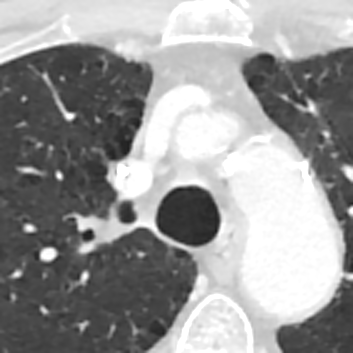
CT of the lungs, four magnified axial slices from top to bottom, lung window.
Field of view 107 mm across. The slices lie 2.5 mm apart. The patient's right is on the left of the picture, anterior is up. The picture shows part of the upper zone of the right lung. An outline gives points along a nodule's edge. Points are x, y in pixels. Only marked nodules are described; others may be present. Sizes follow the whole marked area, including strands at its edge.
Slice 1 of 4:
There is a solid pulmonary nodule in the right upper lung, measuring about 1.8 x 1.4 cm. It is dense throughout, with no ground-glass part. Its outline runs through 136,223 121,223 117,219 115,205 110,209 110,216 104,220 92,215 78,219 80,231 91,232 96,247 131,234 137,228.
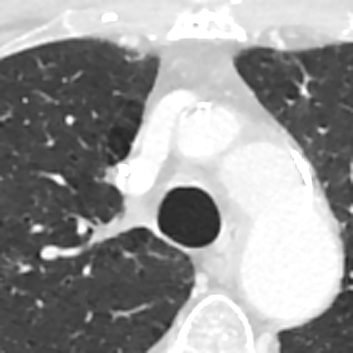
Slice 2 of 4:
It measures about 1.4 x 0.6 cm on this slice. It is larger on the slices above. Outline: 131,228 123,218 99,225 90,237 89,246 128,232.
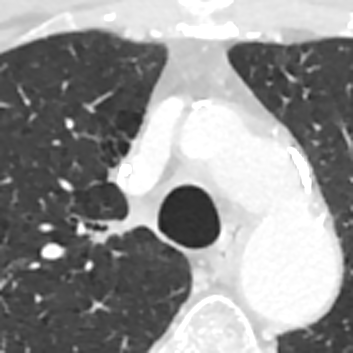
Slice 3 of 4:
The pulmonary nodule measures about 1.2 x 0.5 cm here. It is larger on the slices above. Outline: 133,225 127,220 111,223 110,229 98,238 98,244 106,244 115,234 126,234.
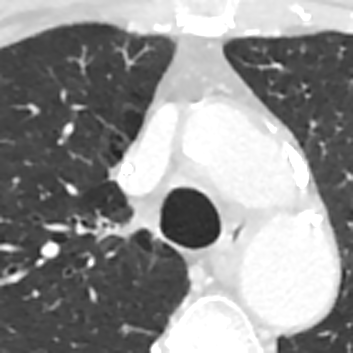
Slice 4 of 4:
About 0.8 x 0.5 cm here. It is larger on the slices above. Its edge follows 141,228 132,219 116,234 119,237 130,237.
Summary: Solid pulmonary nodule in the upper zone of the right lung. It is 1.8 x 1.4 cm at its widest and spans 12 mm craniocaudally.